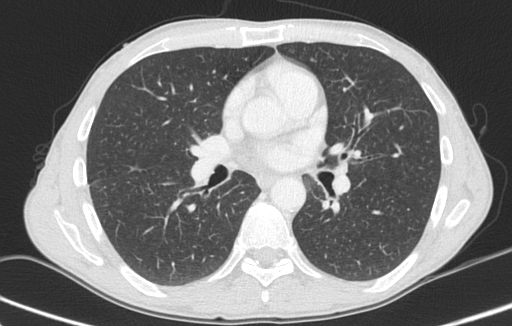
Chest CT, contrast-enhanced, series of four axial images, cranial to caudal, lung window (level -500, width 1500 HU).
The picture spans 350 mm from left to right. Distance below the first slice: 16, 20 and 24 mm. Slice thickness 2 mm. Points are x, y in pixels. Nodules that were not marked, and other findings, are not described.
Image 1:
No marked nodule on this slice.
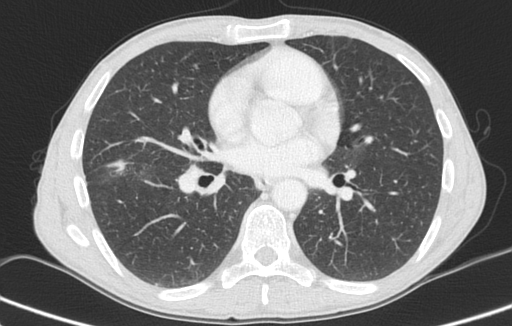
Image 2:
There is a solid mass in the right lung, measuring about 13 by 10 mm. It is larger on the slices below. Position: (120, 164).
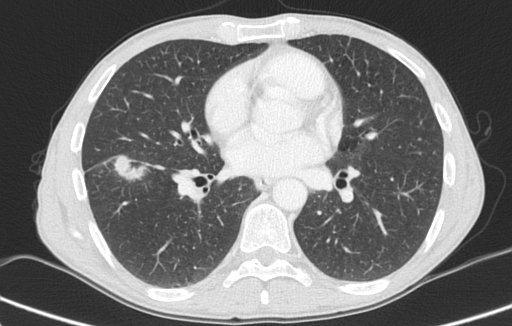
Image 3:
The mass measures about 27 by 17 mm here. It is larger on the slices below. Location on the image: (122, 165).
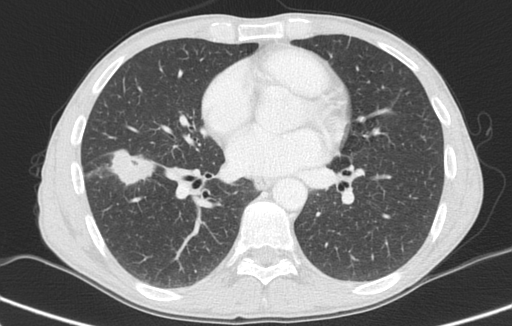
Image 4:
The mass measures about 32 by 26 mm here. Position: (131, 170).
IMPRESSION: Solid mass in the right lung, up to 32 mm on these images.